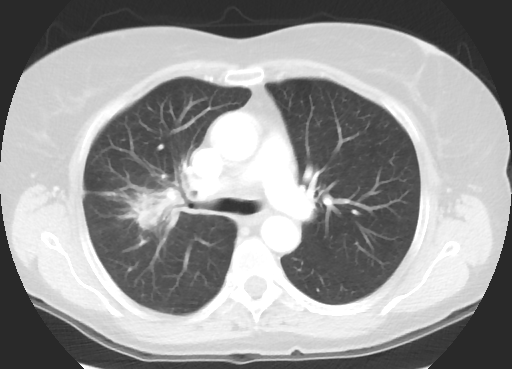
CT of the lungs, contrast-enhanced, transverse slice through the upper lungs, lung window.
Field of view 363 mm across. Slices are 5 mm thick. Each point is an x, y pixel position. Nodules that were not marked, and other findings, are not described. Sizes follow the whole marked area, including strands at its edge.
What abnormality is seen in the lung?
This slice shows a solid lung mass of about 36 by 20 mm in the right upper lobe.
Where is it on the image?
It lies at (153, 208).